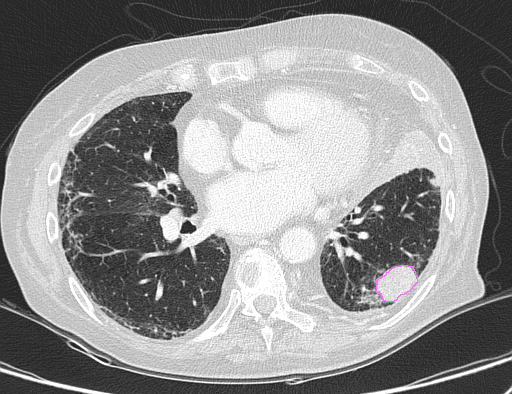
Thoracic CT with intravenous contrast, axial slice, lung window (level -500, width 1500 HU).
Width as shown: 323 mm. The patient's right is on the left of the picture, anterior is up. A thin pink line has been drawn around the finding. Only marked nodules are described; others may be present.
FINDINGS: Solid nodule in the left lung, posterior, against the costal pleura, about 2.7 x 2.0 cm.
Conclusion: Left lung: solid nodule, 2.7 cm.